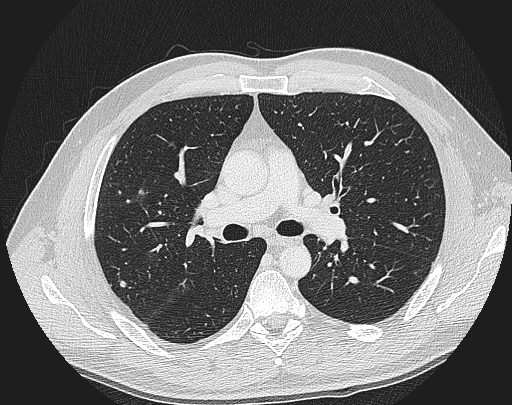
Thoracic CT with intravenous contrast, seven axial slices from top to bottom, lung window settings.
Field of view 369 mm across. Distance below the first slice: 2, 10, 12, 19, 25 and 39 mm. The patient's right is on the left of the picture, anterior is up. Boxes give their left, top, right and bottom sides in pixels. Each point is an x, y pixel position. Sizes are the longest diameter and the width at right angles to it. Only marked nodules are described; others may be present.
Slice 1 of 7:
Four nodules are seen on this slice. (1) 3 mm lung nodule in the right mid zone, at (120, 192). (2) 5 mm lung nodule in the right mid zone, posterior, subpleural, at (122, 284). (3) 4 mm lung nodule in the mid zone of the right lung, surrounded by aerated lung, at (128, 201). (4) 4 mm lung nodule in the mid zone of the right lung, at (142, 192).
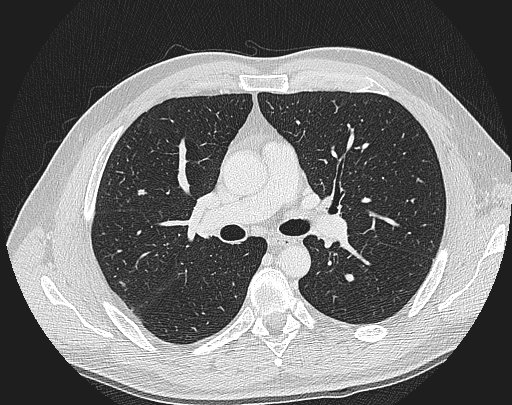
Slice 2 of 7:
Lung nodule in the right mid lung, surrounded by aerated lung, about 6 by 4 mm. It lies within left=138, top=190, right=146, bottom=195.
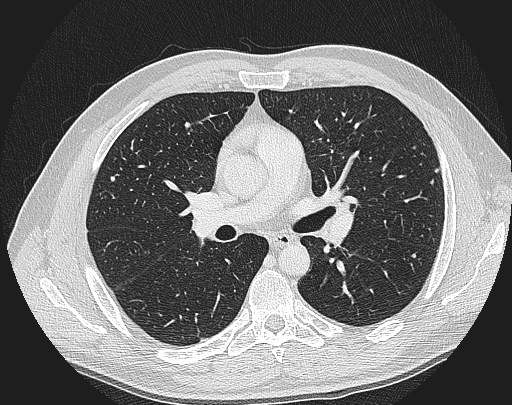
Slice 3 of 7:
There are three pulmonary nodules on this slice. (1) Lung nodule, 4 mm, in the right mid zone, at (112, 178). (2) 4 mm lung nodule in the mid zone of the left lung, at (414, 256). (3) Lung nodule, 4 mm, in the mid zone of the left lung, at (437, 170).
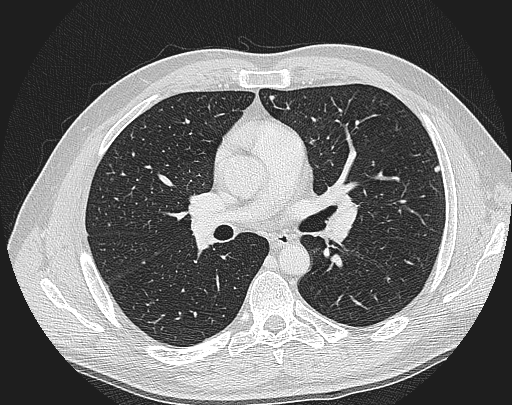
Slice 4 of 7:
This slice shows two pulmonary nodules. (1) Lung nodule, 3 mm, anterior, at (272, 98). (2) 5 mm lung nodule in the left mid lung, against the costal pleura, at (437, 169).
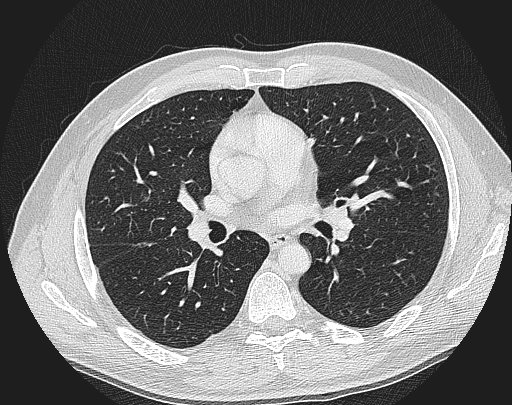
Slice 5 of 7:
Solid lung nodule in the left mid zone, anteriorly, abutting the mediastinal or hilar structures, about 7 by 5 mm. Position: (311, 141).
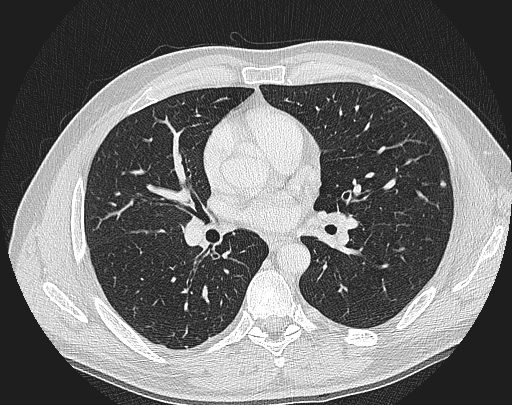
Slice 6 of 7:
This slice shows a lung nodule of about 5 mm in the left mid zone, peripheral. Distance to the pleura is about 4 mm. It lies at (443, 184).
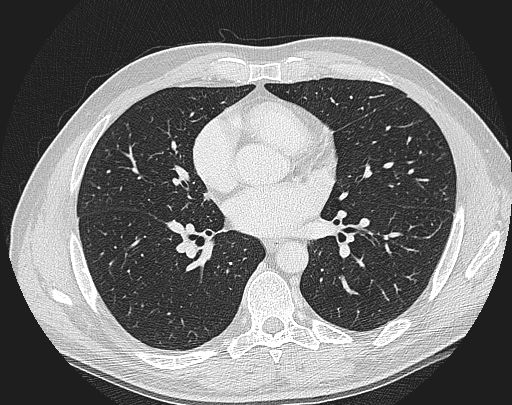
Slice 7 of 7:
Solid lung nodule in the right lung, about 6 by 4 mm. It is larger on the slices below. Location on the image: left=205, top=194, right=211, bottom=200.
Summary: These slices show multiple nodules in both lungs.